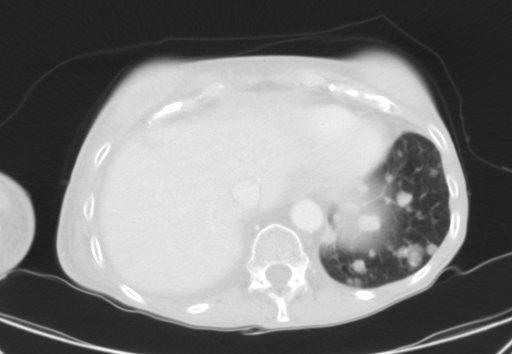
CT of the lungs, contrast-enhanced, axial slice, lung window.
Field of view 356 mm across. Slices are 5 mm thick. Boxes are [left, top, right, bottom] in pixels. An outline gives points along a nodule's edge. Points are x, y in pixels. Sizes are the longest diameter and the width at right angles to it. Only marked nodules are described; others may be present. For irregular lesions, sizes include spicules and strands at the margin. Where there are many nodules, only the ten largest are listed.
Numerous pulmonary lesions are seen on this slice. (1) 6 mm nodule in the left lower lung, within [334, 214, 340, 220]. (2) Nodule, 12 by 7 mm, in the left lower zone, posterior, abutting the pleura, outline 347,279 347,282 350,285 363,285 357,278 354,281 350,278. (3) Nodule, 12 by 9 mm, in the lower zone of the left lung, posteriorly, outline 354,262 352,264 352,268 356,272 364,274 367,270 363,262. (4) Nodule, 6 by 4 mm, in the left lower lung, within [360, 186, 367, 193]. (5) Solid nodule, 17 by 14 mm, in the left lower lobe, away from the chest wall, outline 357,219 358,224 370,233 375,232 378,229 378,215 363,215. (6) 7 mm nodule in the left lower lung, posterior, within [368, 249, 377, 259]. (7) Nodule, 6 by 4 mm, in the left lower lung, within [384, 197, 390, 206]. (8) 17 by 11 mm nodule in the left lower lung, surrounded by aerated lung, outline 400,191 397,197 398,203 400,206 405,207 409,212 411,212 412,208 409,204 411,201 411,196 406,192. (9) 35 by 18 mm group of merging nodules or irregular mass in the left lower lobe, posteriorly, outline 388,247 393,256 406,257 408,266 411,269 420,266 427,254 433,254 438,248 434,244 431,244 427,248 419,244 411,244 394,251 391,247. (10) 9 mm nodule in the lower zone of the left lung, in contact with the chest wall pleura, within [427, 168, 438, 177].